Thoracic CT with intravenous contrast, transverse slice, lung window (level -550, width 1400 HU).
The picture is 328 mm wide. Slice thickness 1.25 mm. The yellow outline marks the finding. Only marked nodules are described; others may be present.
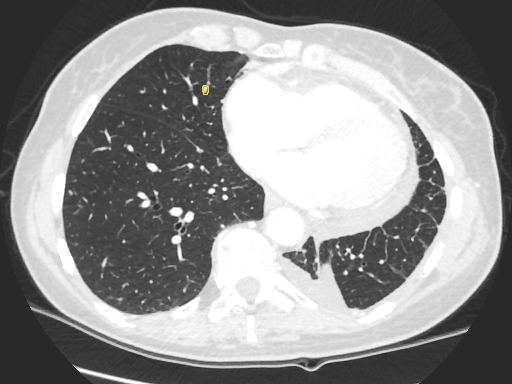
- Findings: Nodule in the lower zone of the right lung, anteriorly, surrounded by aerated lung, about 0.5 x 0.3 cm.
- Impression: Nodule in the right lower zone, 0.4 cm in average diameter.